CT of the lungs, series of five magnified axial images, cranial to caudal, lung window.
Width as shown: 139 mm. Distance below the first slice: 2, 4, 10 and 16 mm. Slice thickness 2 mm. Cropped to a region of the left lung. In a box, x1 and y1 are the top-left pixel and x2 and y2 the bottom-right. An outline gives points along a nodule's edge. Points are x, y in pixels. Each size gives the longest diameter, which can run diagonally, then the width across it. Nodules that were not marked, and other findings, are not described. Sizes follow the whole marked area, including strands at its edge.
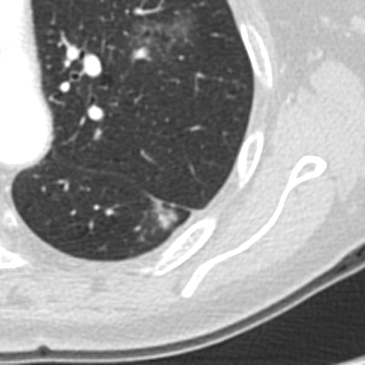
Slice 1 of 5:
A solid pulmonary nodule is seen in the left lung; it measures about 1.2 x 1.0 cm on this slice. It is larger on the slices below. Position: x1=153 y1=199 x2=181 y2=229.
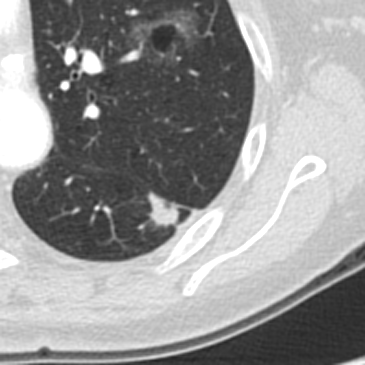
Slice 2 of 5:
The pulmonary nodule measures about 1.5 x 1.2 cm here. It is larger on the slices below. Position: x1=148 y1=194 x2=183 y2=226.
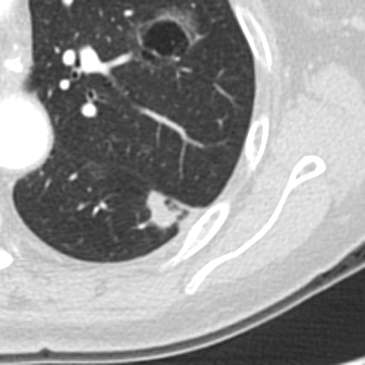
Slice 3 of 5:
About 1.5 x 1.2 cm here. Location on the image: x1=147 y1=192 x2=184 y2=228.
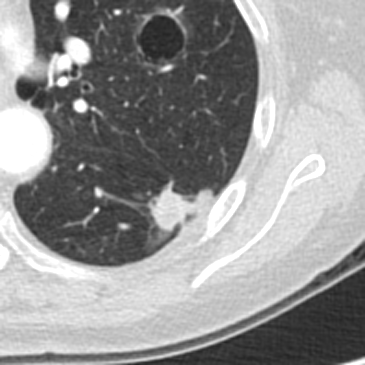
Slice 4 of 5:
About 2.6 x 1.9 cm here. It is of uniform soft-tissue density and hides the vessels within it. It lies within x1=147 y1=183 x2=215 y2=233.
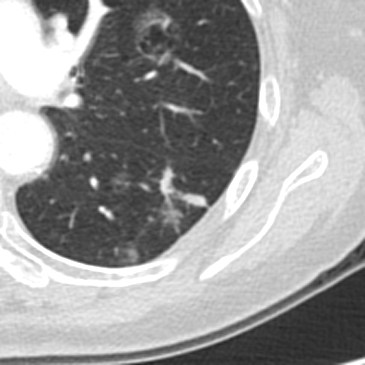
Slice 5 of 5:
At this level it is about 2.3 x 1.7 cm. Its outline runs through 168,166 164,170 160,185 167,204 168,223 179,224 181,214 174,207 172,202 174,198 207,209 207,199 200,195 186,194 171,183 174,168.
Summary: Solid pulmonary nodule in the left lung. It has a volume of about 3.2 mL and a craniocaudal extent of 18 mm.